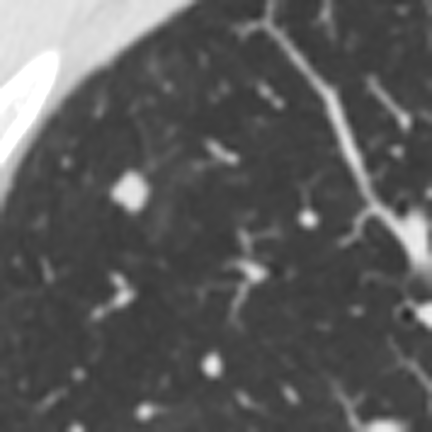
CT of the lungs, magnified axial slice, lung window settings.
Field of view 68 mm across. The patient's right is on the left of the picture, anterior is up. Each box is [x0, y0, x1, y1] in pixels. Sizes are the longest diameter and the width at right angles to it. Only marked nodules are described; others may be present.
On this image: This slice shows a nodule of about 0.4 x 0.4 cm in the lung, surrounded by aerated lung. Location on the image: [117, 180, 143, 206].